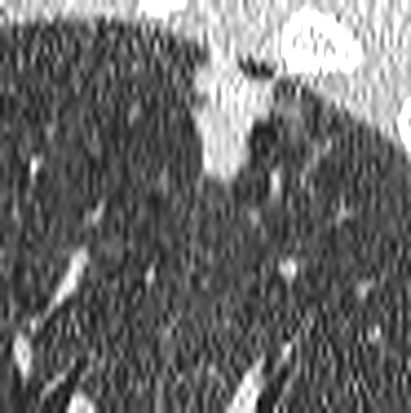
CT of the lungs, sagittal reconstruction, magnified, lung window settings.
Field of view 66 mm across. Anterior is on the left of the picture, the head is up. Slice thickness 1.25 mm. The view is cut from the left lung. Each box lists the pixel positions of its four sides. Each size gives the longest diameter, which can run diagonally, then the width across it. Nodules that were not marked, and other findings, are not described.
FINDINGS: Solid pulmonary nodule in the left lung, about 13 x 12 mm. It is of uniform soft-tissue density and hides the vessels within it. Position: left=195, top=109, right=257, bottom=178.
IMPRESSION: Left lung: solid pulmonary nodule, 13 mm.